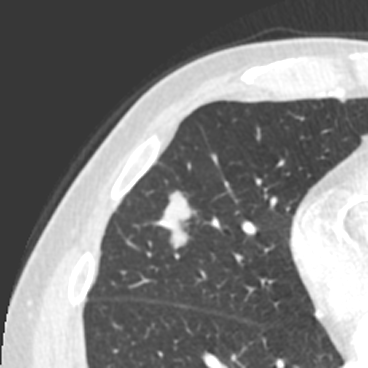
Chest CT, seven magnified axial slices from top to bottom, lung window settings.
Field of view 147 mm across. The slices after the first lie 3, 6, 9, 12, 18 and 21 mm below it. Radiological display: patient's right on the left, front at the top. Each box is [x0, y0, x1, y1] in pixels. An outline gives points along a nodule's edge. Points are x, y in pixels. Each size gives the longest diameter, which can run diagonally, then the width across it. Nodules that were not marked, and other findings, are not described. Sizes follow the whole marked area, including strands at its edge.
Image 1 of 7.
This slice shows a solid mass of about 21 x 12 mm in the lung. Position: [160, 193, 189, 245].
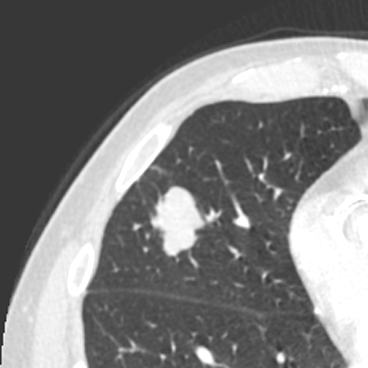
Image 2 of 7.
There is a solid mass in the lung, measuring about 27 x 20 mm. Position: [153, 188, 201, 254].
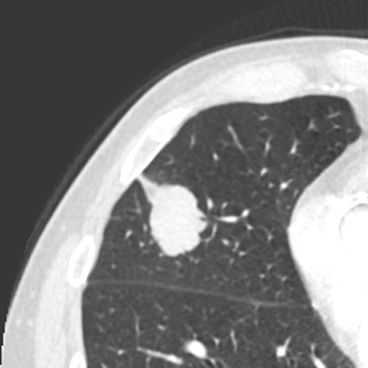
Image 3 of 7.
There is a solid mass in the lung, close to the pleura, measuring about 33 x 22 mm. It is dense throughout, with no ground-glass part. Location on the image: [143, 180, 204, 254].
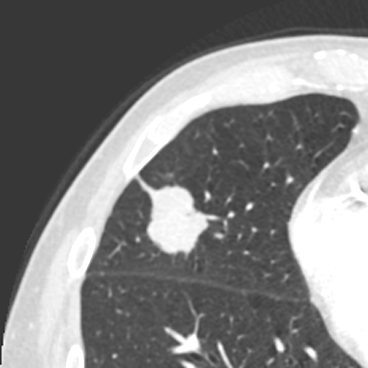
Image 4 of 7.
This slice shows a solid mass of about 30 x 26 mm in the lung, peripheral. Location on the image: [147, 188, 213, 251].
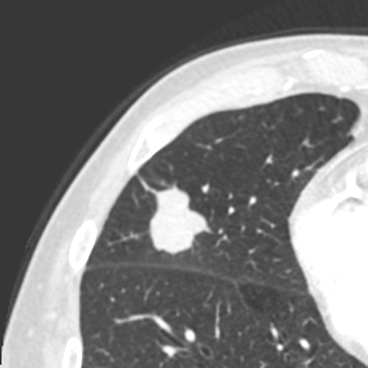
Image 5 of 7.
There is a solid mass in the lung, close to the pleura, measuring about 26 x 22 mm. It lies within [151, 188, 205, 251].
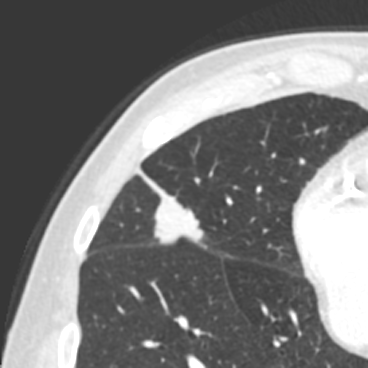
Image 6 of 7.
Solid mass in the lung, about 32 x 16 mm. Its edge follows 145,178 162,196 156,214 156,234 163,241 181,233 198,238 201,233 195,228 197,223 192,214.
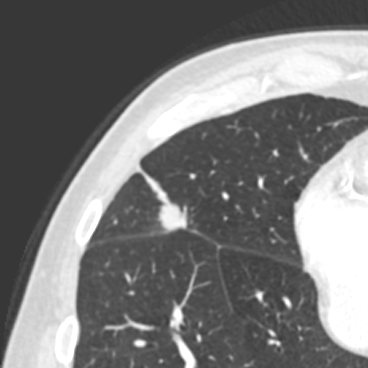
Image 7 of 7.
An elongated, band-like lesion is seen in the lung; it measures about 30 x 8 mm on this slice. Its outline runs through 139,165 136,171 145,177 164,204 161,215 164,225 169,228 183,225 184,219 179,216 177,209 171,206 167,195.
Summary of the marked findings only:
Solid mass in the lung, up to 33 mm on these images.